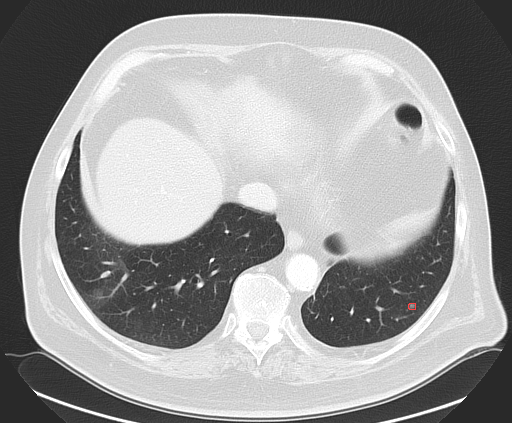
Thoracic CT with intravenous contrast, axial image, lung window (level -550, width 1400 HU).
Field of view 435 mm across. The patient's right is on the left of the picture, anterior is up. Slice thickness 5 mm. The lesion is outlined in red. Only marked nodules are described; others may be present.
Description: There is a nodule in the lower zone of the left lung, posteriorly, subpleural, measuring about 5 mm.
Conclusion: Lower zone of the left lung: nodule, 5 mm in average diameter.